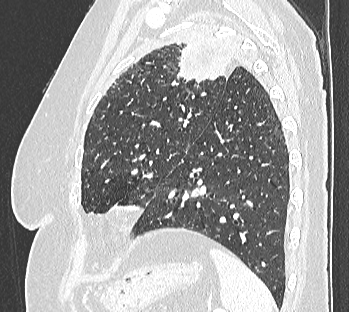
CT of the lungs, contrast-enhanced, sagittal reformatted image, lung window (level -600, width 1500 HU).
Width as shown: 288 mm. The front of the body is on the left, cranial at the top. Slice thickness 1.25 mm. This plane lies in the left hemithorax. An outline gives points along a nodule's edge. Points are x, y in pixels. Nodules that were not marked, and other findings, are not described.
FINDINGS: A solid mass is seen in the upper zone of the left lung; it measures about 51 by 33 mm on this plane. It is dense throughout, with no ground-glass part. Its outline runs through (177, 64) (180, 76) (196, 81) (230, 75) (238, 66) (228, 51) (199, 42) (187, 44).